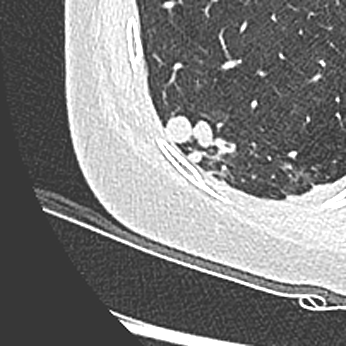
Thoracic CT, targeted axial slice, lung window (level -600, width 1500 HU).
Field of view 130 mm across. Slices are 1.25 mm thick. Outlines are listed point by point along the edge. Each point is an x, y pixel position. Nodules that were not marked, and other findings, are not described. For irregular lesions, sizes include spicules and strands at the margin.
- Findings: At least two nodules are seen on this slice. (1) 2.8 x 1.3 cm cluster of touching nodules or irregular nodule, in contact with the chest wall pleura, outline (166, 122) (174, 143) (185, 143) (192, 136) (202, 149) (215, 145) (221, 153) (235, 151) (235, 144) (226, 147) (224, 141) (214, 141) (204, 120) (192, 128) (184, 116). (2) Solid nodule, 0.6 x 0.5 cm, against the costal pleura, outline (190, 153) (188, 157) (192, 163) (198, 163) (203, 154) (201, 151).
- Impression: Multiple pulmonary nodules, up to 2.8 cm here.